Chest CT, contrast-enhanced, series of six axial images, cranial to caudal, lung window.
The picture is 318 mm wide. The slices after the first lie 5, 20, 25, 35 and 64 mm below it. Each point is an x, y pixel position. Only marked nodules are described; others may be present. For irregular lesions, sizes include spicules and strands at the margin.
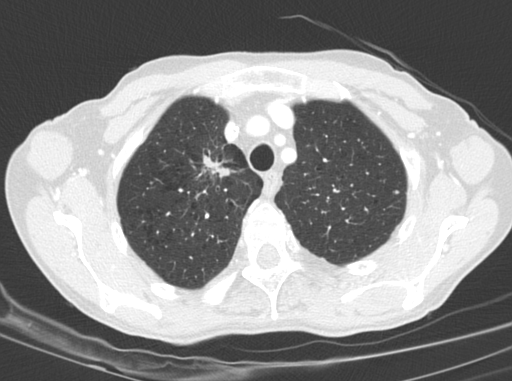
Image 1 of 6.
There is a solid nodule in the right upper zone, measuring about 20 x 9 mm. Location on the image: (216, 168).
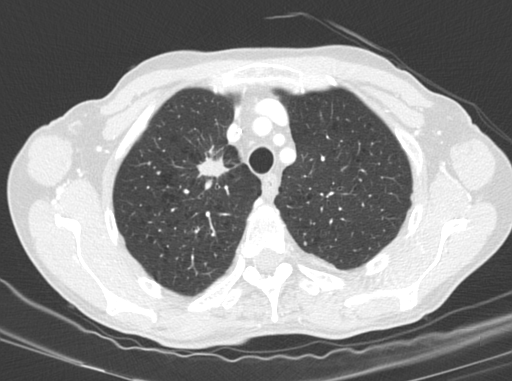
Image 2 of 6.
At this level it is about 18 x 12 mm. Location on the image: (208, 168).
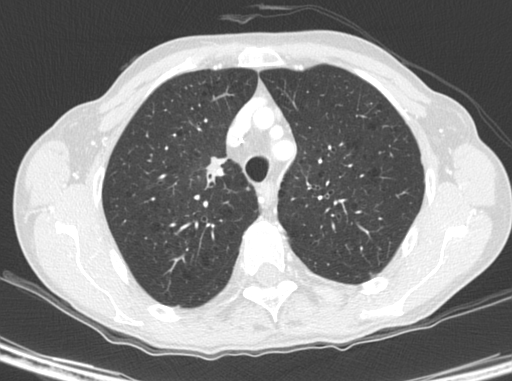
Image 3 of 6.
The nodule measures about 16 x 8 mm here. It lies at (216, 164).
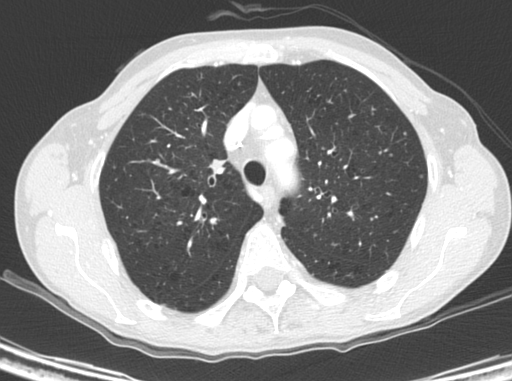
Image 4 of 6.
About 10 x 6 mm here. Position: (217, 164).
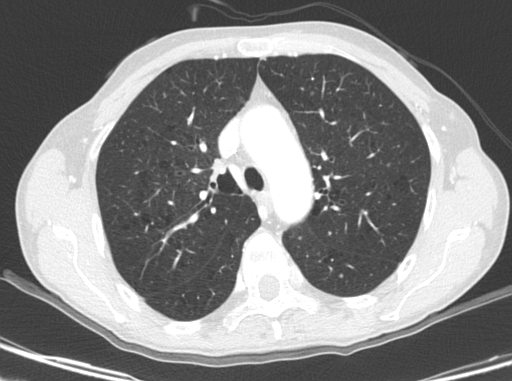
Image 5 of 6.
It measures about 14 x 8 mm on this slice. It lies at (219, 165).
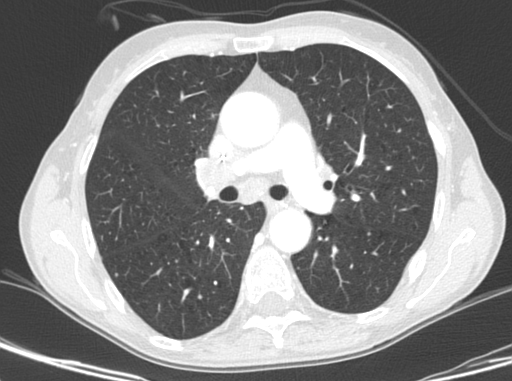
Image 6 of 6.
No nodule is recorded at this level.
IMPRESSION: Solid nodule in the right upper zone, up to 20 mm on these images.